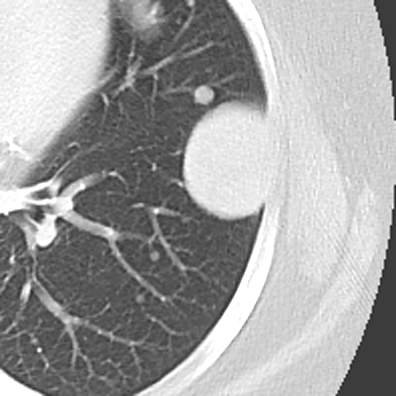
CT of the chest, enlarged transverse slice, lung window settings.
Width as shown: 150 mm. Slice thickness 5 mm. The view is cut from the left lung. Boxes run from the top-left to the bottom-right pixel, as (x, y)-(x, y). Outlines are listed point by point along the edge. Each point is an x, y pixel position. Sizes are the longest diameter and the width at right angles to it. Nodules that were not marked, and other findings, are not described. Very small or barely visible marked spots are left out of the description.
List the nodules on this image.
At least four lesions are seen on this slice. (1) 4 mm lung nodule in the left lung, away from the chest wall, within (32, 338)-(39, 345). (2) 4 mm lung nodule in the left lung, away from the chest wall, within (135, 296)-(144, 305). (3) 4 mm lung nodule in the left lung, away from the chest wall, within (149, 253)-(160, 262). (4) 44 by 33 mm solid lung mass in the left lung, against the costal pleura, outline (225, 107) (205, 117) (197, 127) (189, 153) (187, 183) (206, 213) (224, 220) (242, 220) (256, 216) (264, 206) (268, 190) (270, 123) (264, 115) (252, 107).